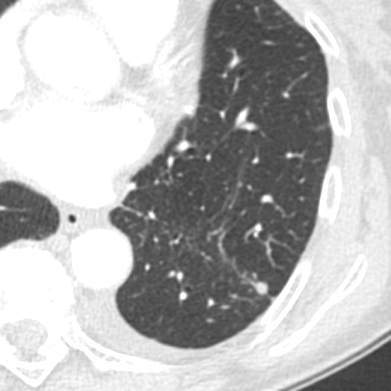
Chest CT, seven magnified axial slices from top to bottom, lung window settings.
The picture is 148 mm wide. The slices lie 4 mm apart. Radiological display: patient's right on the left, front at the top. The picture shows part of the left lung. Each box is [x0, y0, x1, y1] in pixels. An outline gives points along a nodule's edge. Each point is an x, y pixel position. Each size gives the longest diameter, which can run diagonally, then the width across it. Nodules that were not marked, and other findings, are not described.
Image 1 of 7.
This slice shows a solid lung nodule of about 0.5 x 0.4 cm in the left lung. Location on the image: [258, 282, 267, 294].
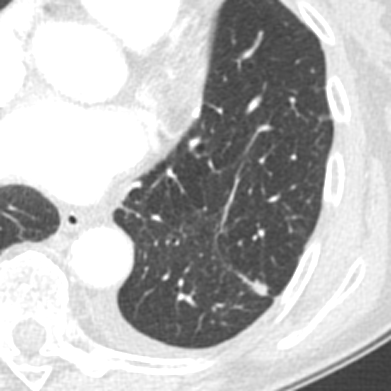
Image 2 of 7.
About 0.7 x 0.5 cm here. Its edge follows 255,281 253,289 256,294 267,296 268,286 258,280.
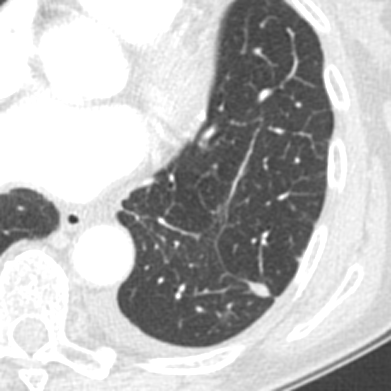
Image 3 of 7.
At this level it is about 1.2 x 0.7 cm. Outline: 246,280 249,290 257,298 264,299 272,296 265,282.
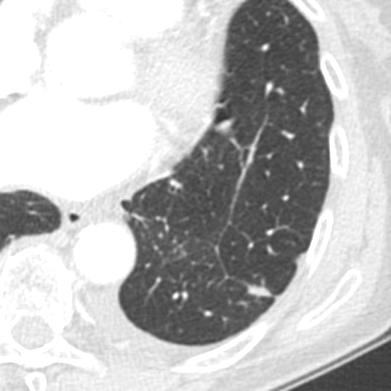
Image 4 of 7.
About 1.0 x 0.5 cm here. Its edge follows 248,284 249,294 257,298 272,296 265,287 255,283.
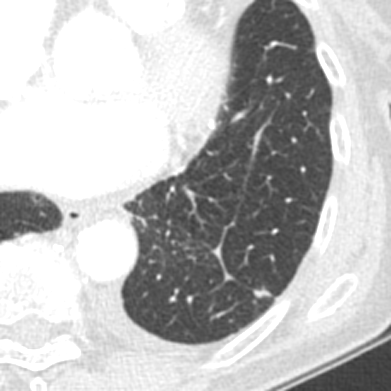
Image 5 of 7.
At this level it is about 0.8 x 0.4 cm. Its edge follows 253,292 258,299 270,298 273,295 267,289 255,289.
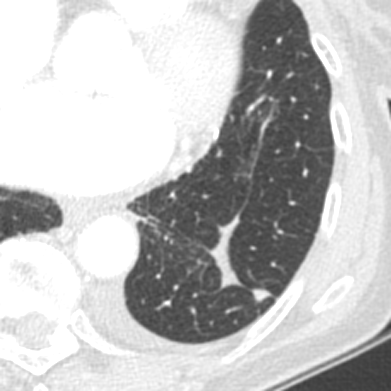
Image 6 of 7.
At this level it is about 0.7 x 0.6 cm. Outline: 253,291 254,300 257,303 270,296 270,292 262,289.
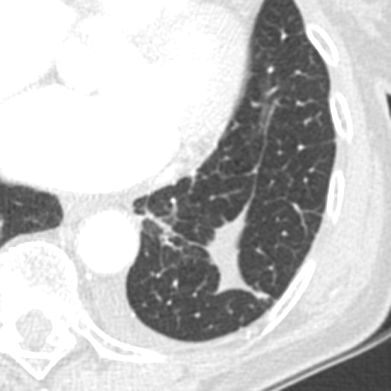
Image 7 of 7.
About 0.7 x 0.4 cm here. Location on the image: [253, 290, 270, 300].
Summary: Solid lung nodule in the left lung, up to 1.2 cm on these images.